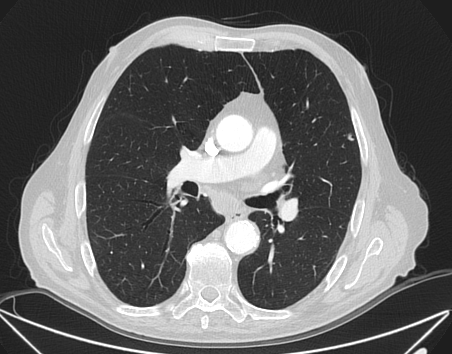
Chest CT with intravenous contrast, axial slice, lung window (level -450, width 1500 HU).
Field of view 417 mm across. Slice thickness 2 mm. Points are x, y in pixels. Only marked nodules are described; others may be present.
{"findings": "A solid nodule is seen in the left mid lung, in contact with the chest wall pleura; it measures about 7 by 5 mm on this slice.", "position": "(350, 137).", "impression": "Left mid zone: solid nodule, 7 mm."}